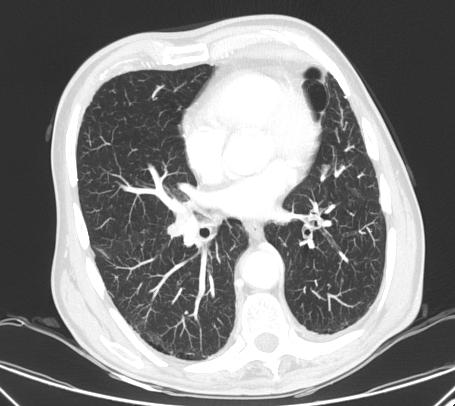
CT of the chest, 8 mm axial MIP, lung window (level -550, width 1400 HU).
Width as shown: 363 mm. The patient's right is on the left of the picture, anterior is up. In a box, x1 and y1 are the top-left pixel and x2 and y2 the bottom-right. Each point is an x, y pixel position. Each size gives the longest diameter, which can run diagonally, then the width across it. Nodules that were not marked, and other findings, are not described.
Findings: This projection shows two pulmonary nodules. (1) Solid nodule, 12 x 12 mm, in the right mid lung, within x1=168 y1=224 x2=181 y2=238. (2) Nodule, 5 x 3 mm, in the right lung, posterior, at (186, 312).
IMPRESSION: Multiple pulmonary nodules in the right lung, up to 12 mm here.